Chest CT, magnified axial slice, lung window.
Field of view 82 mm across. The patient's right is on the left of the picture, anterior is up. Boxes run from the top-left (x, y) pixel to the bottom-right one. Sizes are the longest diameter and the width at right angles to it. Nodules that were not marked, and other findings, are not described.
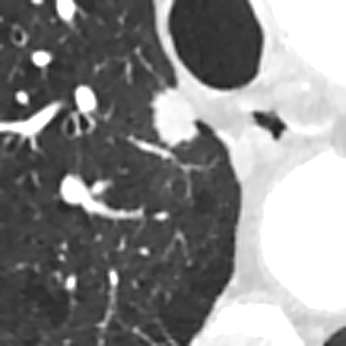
Findings: A solid nodule is seen in the lung, abutting the mediastinal or hilar structures; it measures about 14 by 10 mm on this slice. It is dense throughout, with no ground-glass part. Position: (150, 89) to (199, 145).
Impression: Solid nodule in the lung, 14 mm.